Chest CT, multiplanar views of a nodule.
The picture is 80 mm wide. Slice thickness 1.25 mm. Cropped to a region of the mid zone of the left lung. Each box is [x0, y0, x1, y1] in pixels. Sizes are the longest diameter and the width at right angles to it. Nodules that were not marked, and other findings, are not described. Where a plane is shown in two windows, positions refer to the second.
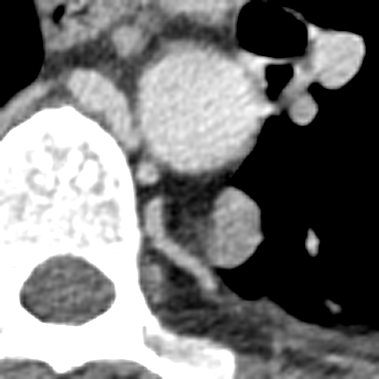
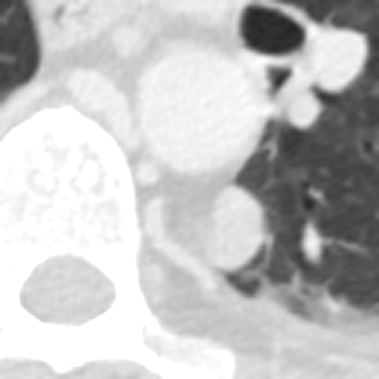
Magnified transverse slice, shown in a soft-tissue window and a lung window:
This slice shows an ovoid solid nodule of about 17 x 12 mm in the mid zone of the left lung, against the mediastinum or hilum. It is of soft-tissue attenuation, about 70 HU. Its bounding box is [208, 190, 261, 269].
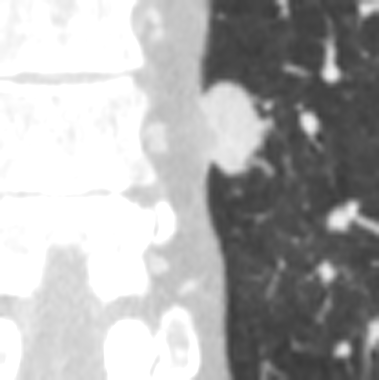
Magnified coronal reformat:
There is a solid nodule in the left mid zone, measuring about 20 x 13 mm. Location on the image: [204, 86, 261, 175].
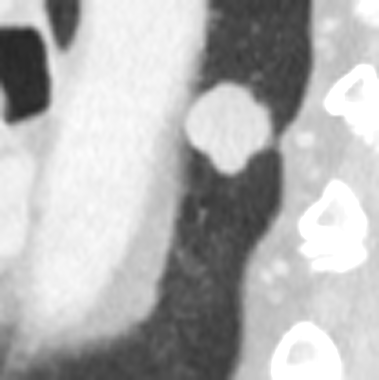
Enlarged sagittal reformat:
This plane shows a solid nodule of about 19 x 17 mm in the left mid zone. Location on the image: [188, 86, 269, 175].
Summary: Solid nodule in the mid zone of the left lung. It has a volume of about 1.7 mL and a craniocaudal extent of 19 mm.